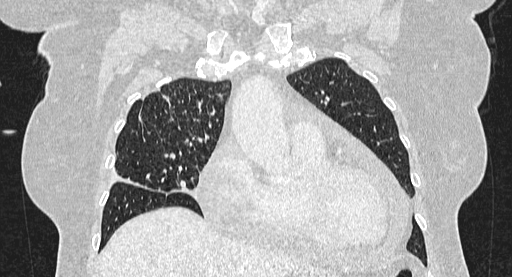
CT of the chest with intravenous contrast, coronal reconstruction, lung window.
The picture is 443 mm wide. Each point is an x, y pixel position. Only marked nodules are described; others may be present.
- Findings: Two nodules are seen on this plane. (1) 0.6 x 0.5 cm nodule in the right lung, at (172, 156). (2) Nodule, 0.3 x 0.3 cm, in the left mid lung, at (392, 138).
- Impression: Multiple pulmonary nodules in both lungs, up to 0.6 cm here.